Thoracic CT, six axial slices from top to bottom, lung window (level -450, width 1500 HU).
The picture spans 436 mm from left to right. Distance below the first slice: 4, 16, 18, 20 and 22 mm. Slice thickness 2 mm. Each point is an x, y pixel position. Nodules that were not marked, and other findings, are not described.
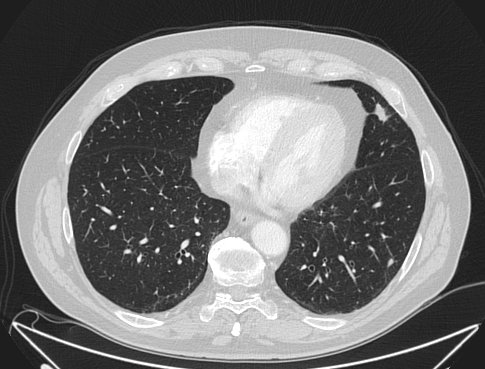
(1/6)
Pulmonary nodule in the lower zone of the left lung, posterior, about 8 x 4 mm. It lies at (391, 262).
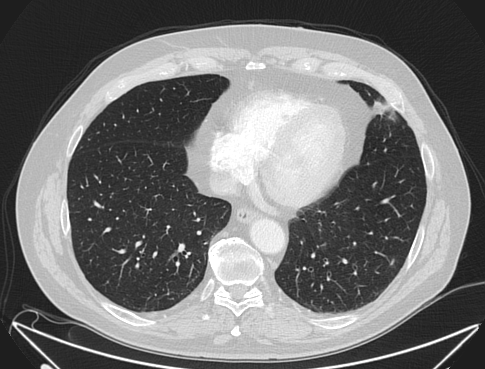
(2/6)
A pulmonary nodule is seen in the left lower zone, posterior; it measures about 7 x 4 mm on this slice. Position: (393, 261).
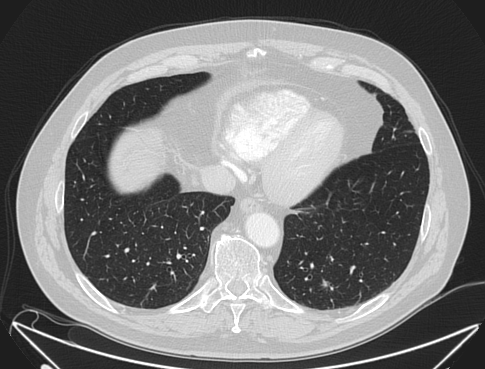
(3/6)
This slice shows a solid pulmonary nodule of about 7 x 5 mm in the left basal zone, posterior. It is larger on the slices below. Location on the image: (326, 284).
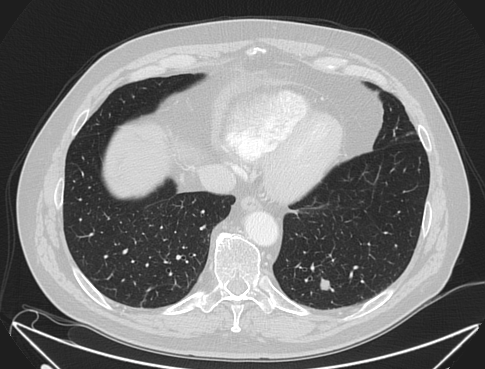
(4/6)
This slice shows a solid pulmonary nodule of about 10 x 9 mm in the basal zone of the left lung, posteriorly, surrounded by aerated lung. It is of uniform soft-tissue density and hides the vessels within it. It lies at (325, 284).
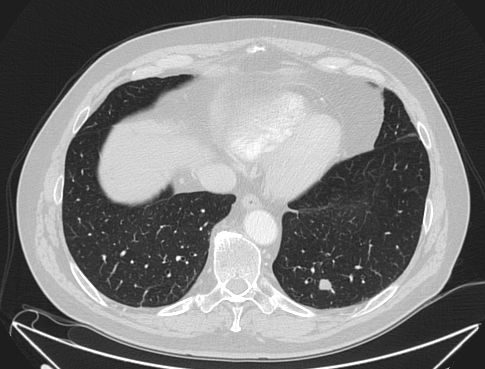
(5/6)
A solid pulmonary nodule is seen in the left basal lung, posterior, away from the chest wall; it measures about 12 x 11 mm on this slice. Location on the image: (324, 284).
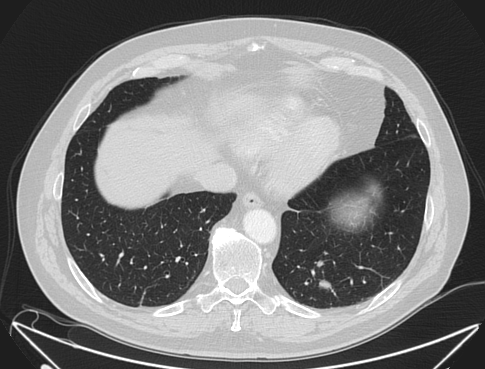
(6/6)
There are two pulmonary nodules on this slice. (1) Pulmonary nodule, 7 mm, in the basal zone of the left lung, posteriorly, away from the chest wall, at (320, 264). (2) 12 x 8 mm solid pulmonary nodule in the left basal lung, posteriorly, surrounded by aerated lung, at (325, 284).
Summary: These slices show multiple nodules in the left lung.